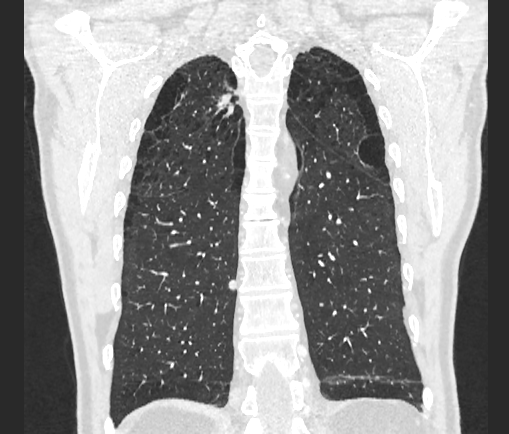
Thoracic CT, coronal reformatted image, lung window settings.
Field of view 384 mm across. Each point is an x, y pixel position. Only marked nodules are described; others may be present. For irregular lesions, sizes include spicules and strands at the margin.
Description: At least two nodules are seen on this plane. (1) 1.6 x 1.3 cm cluster of touching nodules or irregular nodule in the right upper lung, at (225, 103). (2) Solid nodule, 0.8 x 0.7 cm, in the right lower lobe, at (232, 284).
Summary: Multiple pulmonary nodules in the right lung, up to 1.6 cm here.